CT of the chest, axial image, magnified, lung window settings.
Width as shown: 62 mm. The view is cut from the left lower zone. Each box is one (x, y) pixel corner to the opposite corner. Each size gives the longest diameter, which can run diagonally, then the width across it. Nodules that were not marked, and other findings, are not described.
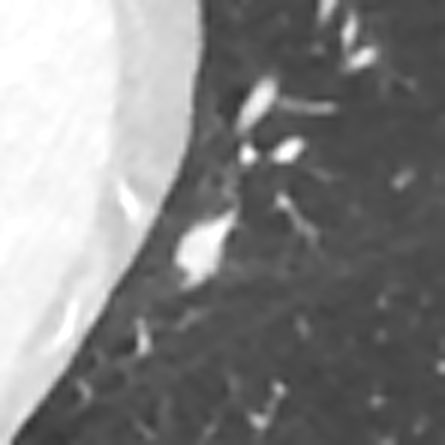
This slice shows a solid pulmonary nodule of about 10 by 6 mm in the left lower zone. Position: (180, 223) to (227, 291).